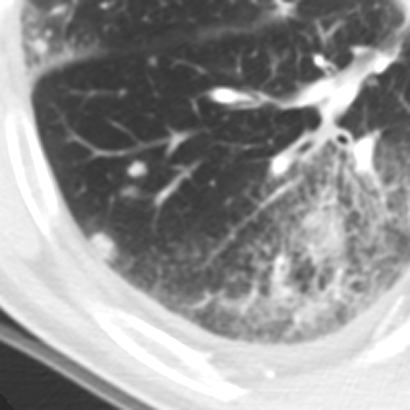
Chest CT, magnified transverse slice, lung window (level -550, width 1400 HU).
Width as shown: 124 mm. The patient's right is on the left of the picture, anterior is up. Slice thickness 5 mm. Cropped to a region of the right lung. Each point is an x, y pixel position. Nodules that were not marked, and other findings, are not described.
- Findings: Three nodules are seen on this slice. (1) 1.0 x 0.6 cm lung nodule in the right lung, in contact with the chest wall pleura, at (104, 244). (2) 0.5 x 0.4 cm lung nodule in the right lung, surrounded by aerated lung, at (140, 169). (3) Solid lung nodule, 1.7 x 1.6 cm, in the right lung, at (327, 238).